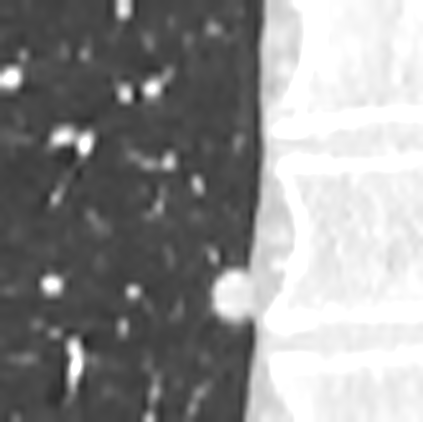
Thoracic CT, enlarged coronal reformat, lung window (level -550, width 1400 HU).
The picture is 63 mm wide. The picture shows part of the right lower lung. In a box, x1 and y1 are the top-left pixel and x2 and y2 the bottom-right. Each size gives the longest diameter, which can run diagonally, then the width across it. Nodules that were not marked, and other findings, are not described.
Solid pulmonary nodule in the right lower zone, about 8 mm. It is dense throughout, with no ground-glass part. It lies within x1=214 y1=270 x2=256 y2=320.